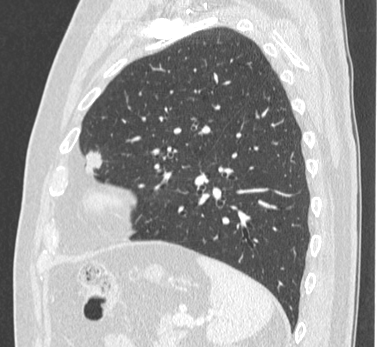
Chest CT, contrast-enhanced, sagittal reconstruction, lung window settings.
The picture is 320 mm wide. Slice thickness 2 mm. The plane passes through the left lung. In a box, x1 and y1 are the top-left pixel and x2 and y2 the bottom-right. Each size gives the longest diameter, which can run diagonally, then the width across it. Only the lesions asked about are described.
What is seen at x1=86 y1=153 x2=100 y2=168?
Solid nodule in the left mid zone, anteriorly, about 1.7 x 1.4 cm. It is of uniform soft-tissue density and hides the vessels within it.